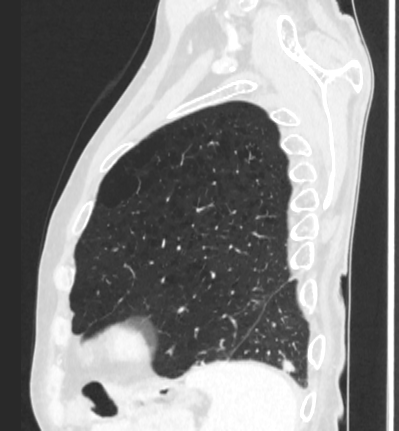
Chest CT, sagittal reconstruction, lung window.
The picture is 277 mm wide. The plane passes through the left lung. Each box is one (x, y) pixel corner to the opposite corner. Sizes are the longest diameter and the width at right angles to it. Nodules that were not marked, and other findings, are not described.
- Findings: Solid lung nodule in the left lung, posterior, about 11 x 9 mm.
- Appearance: It is dense throughout, with no ground-glass part.
- Position: (282, 361) to (294, 371).
- Impression: Solid lung nodule in the left lung, 11 mm.